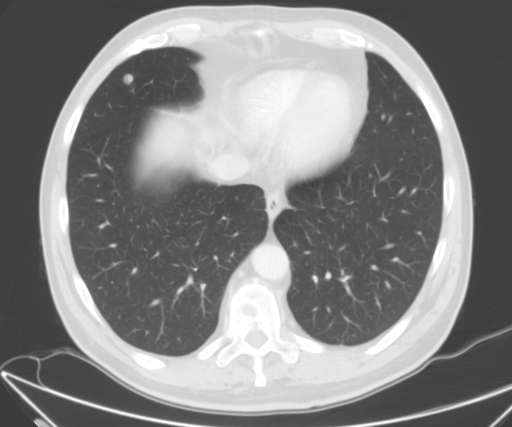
Chest CT, contrast-enhanced, whole-chest slice followed by magnified views.
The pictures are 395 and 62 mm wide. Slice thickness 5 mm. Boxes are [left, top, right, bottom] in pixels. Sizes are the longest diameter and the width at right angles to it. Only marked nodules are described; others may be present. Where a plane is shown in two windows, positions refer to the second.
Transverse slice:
Nodule in the right lower zone, anterior, subpleural, about 10 x 8 mm. Position: [123, 74, 133, 85].
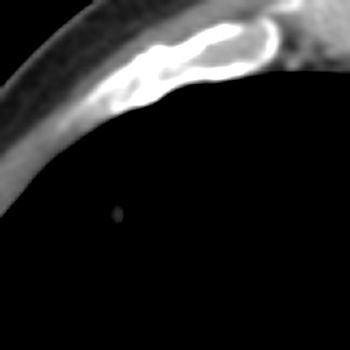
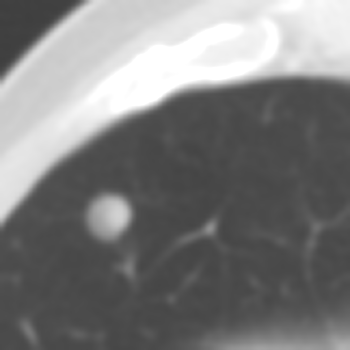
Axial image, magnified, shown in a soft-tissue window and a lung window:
Nodule in the lung, peripheral, about 10 x 8 mm. Position: [86, 194, 133, 245].
IMPRESSION: Nodule in the right lower zone, up to 10 mm on these images.